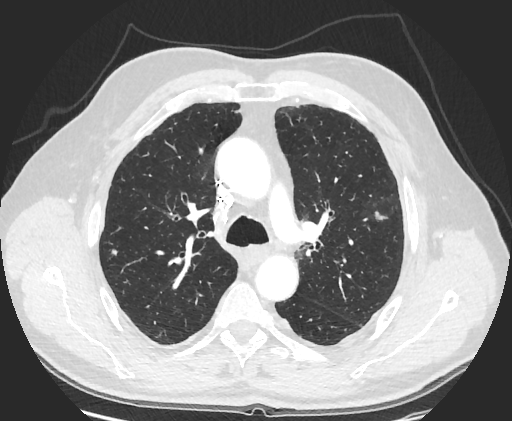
Thoracic CT, contrast-enhanced, axial slice, lung window (level -550, width 1400 HU).
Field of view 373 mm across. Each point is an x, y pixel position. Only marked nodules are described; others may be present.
{"findings": "This slice shows two pulmonary nodules. (1) 0.5 x 0.4 cm nodule in the right upper lung, peripheral, at (114, 252). (2) 0.6 x 0.4 cm nodule in the left upper zone, away from the chest wall, at (377, 215).", "impression": "Two pulmonary nodules, one in each lung, the largest 0.6 cm on this slice."}